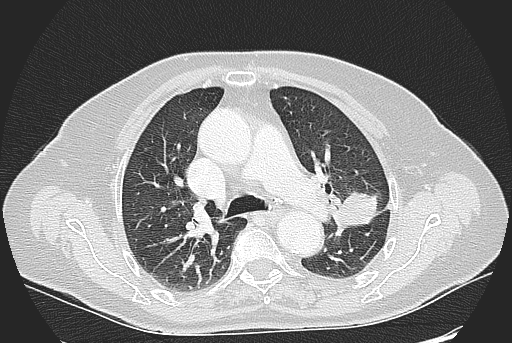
CT of the lungs with intravenous contrast, axial slice, lung window (level -500, width 1500 HU).
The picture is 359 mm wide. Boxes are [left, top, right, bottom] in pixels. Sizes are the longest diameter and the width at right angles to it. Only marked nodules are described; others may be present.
On this image: This slice shows a solid mass of about 2.9 x 2.3 cm in the left upper lobe, against the mediastinum or hilum. It is dense throughout, with no ground-glass part. It lies within [340, 193, 377, 226].